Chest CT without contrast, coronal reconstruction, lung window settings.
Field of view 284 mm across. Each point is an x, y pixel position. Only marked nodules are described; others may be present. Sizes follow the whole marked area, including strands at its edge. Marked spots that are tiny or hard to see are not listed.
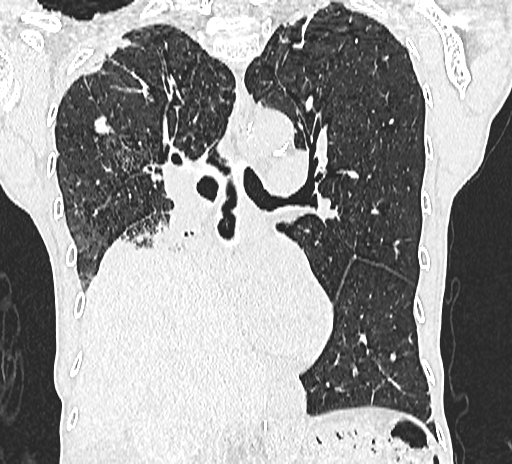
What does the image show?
There is an elongated, band-like lesion in the right lung, measuring about 3.9 x 0.9 cm.
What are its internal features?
It is of uniform soft-tissue density and hides the vessels within it.
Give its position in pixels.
Position: (95, 63).